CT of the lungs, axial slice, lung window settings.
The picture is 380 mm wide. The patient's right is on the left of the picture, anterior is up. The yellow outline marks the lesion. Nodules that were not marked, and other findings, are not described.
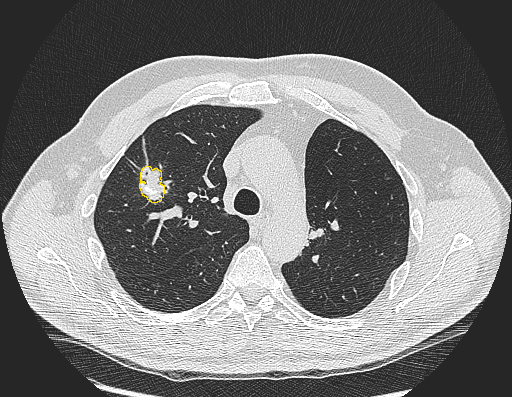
On this image: This slice shows a solid pulmonary nodule of about 2.7 x 1.8 cm in the right upper lobe. It is dense throughout, with no ground-glass part.